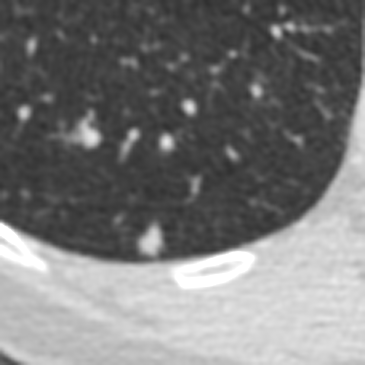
CT of the lungs, enlarged axial image, lung window (level -450, width 1500 HU).
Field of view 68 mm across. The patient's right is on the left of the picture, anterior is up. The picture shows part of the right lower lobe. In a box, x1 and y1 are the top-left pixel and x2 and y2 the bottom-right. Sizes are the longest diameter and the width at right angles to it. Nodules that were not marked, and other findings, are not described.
- Findings: A nodule is seen in the right lower lobe; it measures about 0.5 x 0.3 cm on this slice.
- Position: Its bounding box is x1=141 y1=228 x2=159 y2=251.